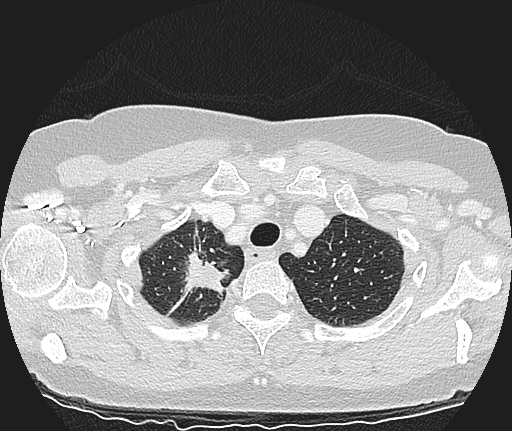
CT of the lungs with intravenous contrast, transverse slice through the upper lungs, lung window settings.
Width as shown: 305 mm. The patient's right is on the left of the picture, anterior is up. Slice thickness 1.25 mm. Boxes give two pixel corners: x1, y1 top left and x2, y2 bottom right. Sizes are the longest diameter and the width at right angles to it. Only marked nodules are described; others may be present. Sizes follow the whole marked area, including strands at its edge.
A solid pulmonary nodule is seen in the right upper lobe; it measures about 31 x 25 mm on this slice. It is dense throughout, with no ground-glass part. Location on the image: x1=185 y1=252 x2=225 y2=295.